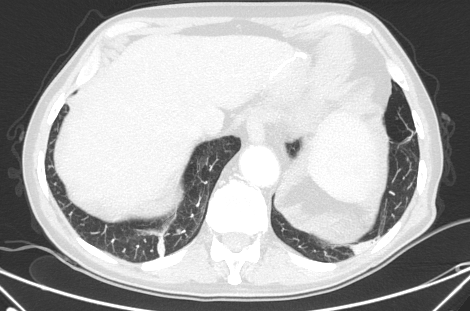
Chest CT, contrast-enhanced, axial maximum intensity projection, 8 mm slab, lung window.
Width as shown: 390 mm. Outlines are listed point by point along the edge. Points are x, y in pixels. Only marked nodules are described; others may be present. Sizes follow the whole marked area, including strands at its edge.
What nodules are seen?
At least two nodules are seen on this projection. (1) Nodule, 5 mm, in the right basal zone, posteriorly, at (178, 231). (2) Cluster of touching nodules or irregular nodule, 26 by 10 mm, in the left basal lung, posteriorly, outline (380, 238) (378, 237) (374, 240) (365, 243) (361, 243) (357, 245) (351, 245) (351, 249) (354, 254) (361, 253) (369, 248).